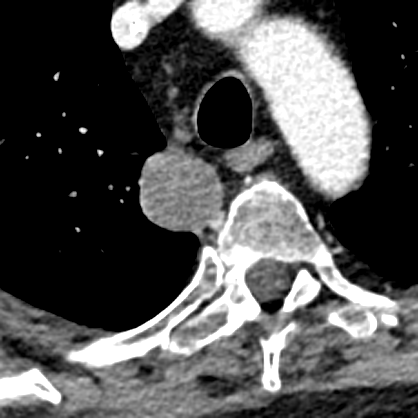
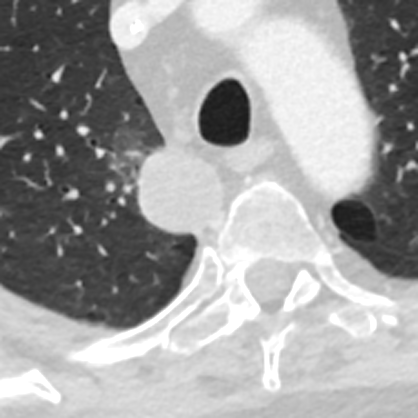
CT of the chest, several views of one mass.
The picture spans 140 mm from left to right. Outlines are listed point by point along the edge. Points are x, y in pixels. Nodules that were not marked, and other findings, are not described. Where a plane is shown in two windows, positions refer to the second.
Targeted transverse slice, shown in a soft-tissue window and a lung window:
This slice shows a round solid mass of about 31 x 27 mm in the lung, abutting the mediastinal or hilar structures. It is dense throughout, with no ground-glass part. It is of soft-tissue attenuation, about 60 HU. Its outline runs through 147,163 140,183 140,207 149,221 171,232 183,232 219,218 224,189 217,174 206,163 187,151 166,151.
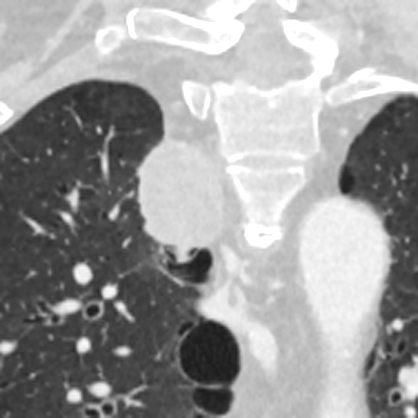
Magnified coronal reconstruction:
The mass measures about 38 x 28 mm here. Its outline runs through 166,140 152,150 140,170 140,200 148,219 148,230 160,240 184,251 206,244 220,233 225,223 222,179 201,150 182,140.
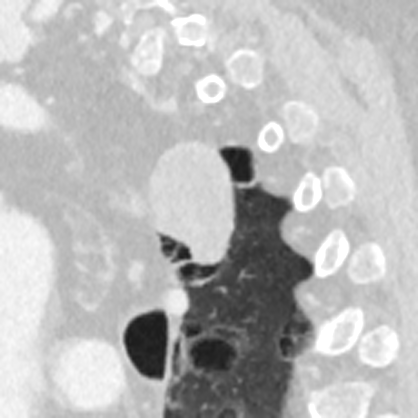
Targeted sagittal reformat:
About 44 x 29 mm here. Outline: 180,140 174,149 161,156 151,179 154,228 185,241 195,251 198,264 215,265 227,248 233,226 231,179 213,143.
Impression: Solid mass in the lung. It has a volume of about 17 mL and a craniocaudal extent of 42 mm.